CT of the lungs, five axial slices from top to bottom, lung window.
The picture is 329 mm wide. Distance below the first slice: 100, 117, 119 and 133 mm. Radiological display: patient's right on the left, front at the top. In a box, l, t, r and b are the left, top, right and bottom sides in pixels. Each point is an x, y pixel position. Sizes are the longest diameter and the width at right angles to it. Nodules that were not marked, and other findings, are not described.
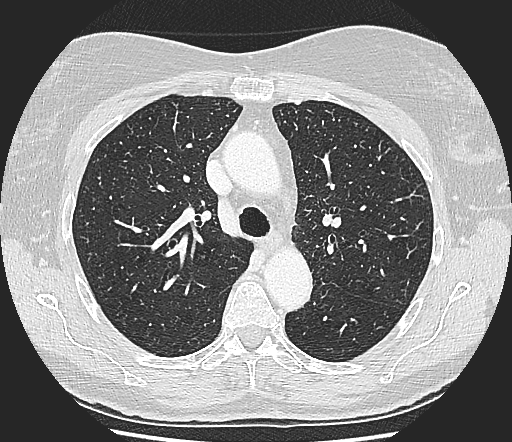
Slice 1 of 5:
Nodule in the upper zone of the right lung, surrounded by aerated lung, about 4 by 2 mm. Position: (203, 257).
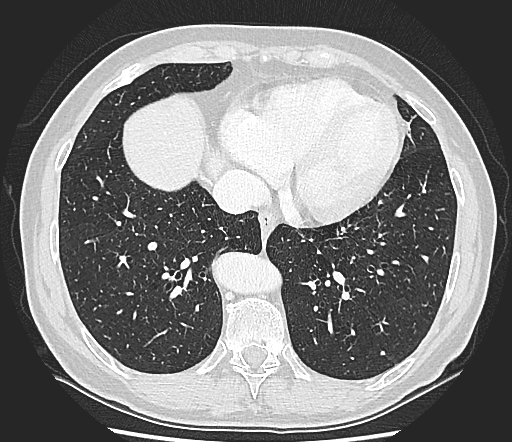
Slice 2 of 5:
A nodule is seen in the lower zone of the left lung, posterior, close to the pleura; it measures about 4 mm on this slice. Position: (382, 352).
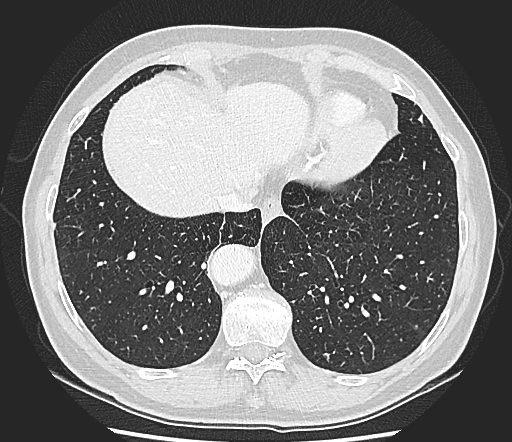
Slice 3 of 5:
There are two pulmonary nodules on this slice. (1) 5 by 3 mm solid nodule in the left lower zone, posterior, at (327, 356). (2) Nodule, 3 mm, in the left lower zone, posterior, at (416, 324).
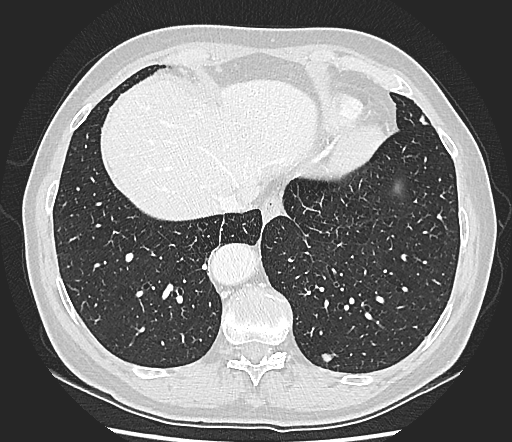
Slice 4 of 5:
There are two pulmonary nodules on this slice. (1) Solid nodule, 9 by 6 mm, in the left lower lung, posterior, subpleural, within l=322, t=354, r=335, b=362. (2) Nodule, 3 mm, in the left lower lung, posteriorly, at (414, 327).
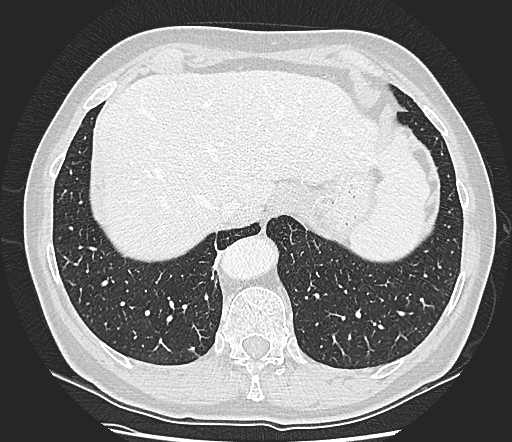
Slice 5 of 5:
A nodule is seen in the basal zone of the right lung, posterior, subpleural; it measures about 4 mm on this slice. It lies at (192, 348).
Impression: Multiple pulmonary nodules in both lungs.